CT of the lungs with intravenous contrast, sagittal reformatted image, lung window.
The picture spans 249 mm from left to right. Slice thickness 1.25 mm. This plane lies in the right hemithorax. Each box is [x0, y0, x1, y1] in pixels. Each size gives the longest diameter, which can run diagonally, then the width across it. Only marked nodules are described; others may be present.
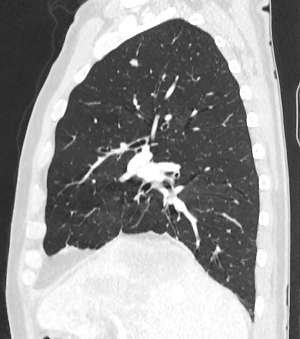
- Findings: This plane shows a solid pulmonary nodule of about 7 mm in the right upper lobe.
- Position: Its bounding box is [131, 59, 138, 65].
- Impression: Right upper lobe: solid pulmonary nodule, 7 mm in average diameter.